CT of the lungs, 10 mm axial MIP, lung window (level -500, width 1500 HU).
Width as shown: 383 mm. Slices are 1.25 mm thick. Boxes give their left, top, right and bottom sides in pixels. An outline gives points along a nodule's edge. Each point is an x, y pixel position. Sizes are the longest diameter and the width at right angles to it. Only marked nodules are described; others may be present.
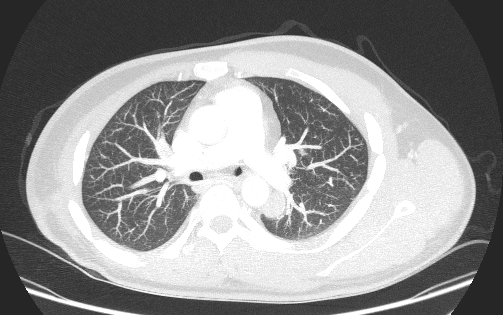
FINDINGS: This projection shows two pulmonary nodules. (1) 25 by 17 mm solid pulmonary nodule in the mid zone of the left lung, posteriorly, outline (282, 189) (278, 189) (267, 197) (261, 210) (266, 217) (277, 218) (285, 210) (286, 200). (2) 11 by 6 mm solid pulmonary nodule in the left lung, within left=298, top=145, right=307, bottom=155.
IMPRESSION: Two pulmonary nodules in the left lung, the largest 25 mm on this projection.